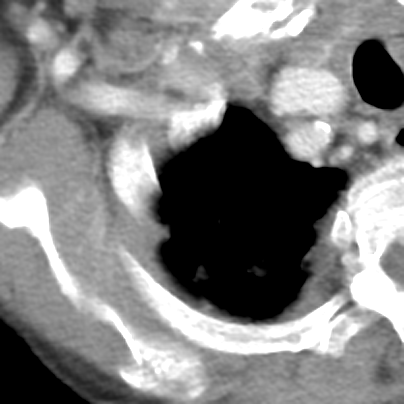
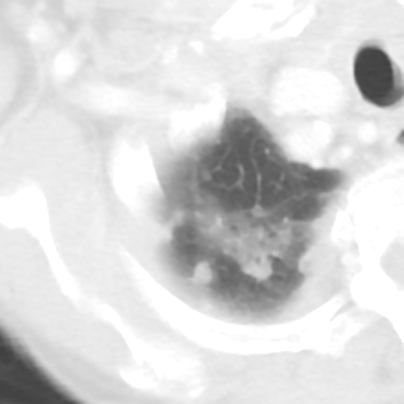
Chest CT, targeted transverse slice, shown in a soft-tissue window and a lung window.
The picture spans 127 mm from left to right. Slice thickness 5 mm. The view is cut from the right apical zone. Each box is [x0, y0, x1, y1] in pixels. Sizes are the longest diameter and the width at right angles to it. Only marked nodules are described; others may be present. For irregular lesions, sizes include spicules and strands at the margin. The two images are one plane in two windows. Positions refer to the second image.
This slice shows at least two lesions. (1) 0.8 x 0.6 cm nodule in the right lung, against the costal pleura, within [193, 259, 212, 283]. (2) 3.9 x 2.9 cm irregular mass or group of merging nodules in the right apical lung, within [174, 172, 291, 281].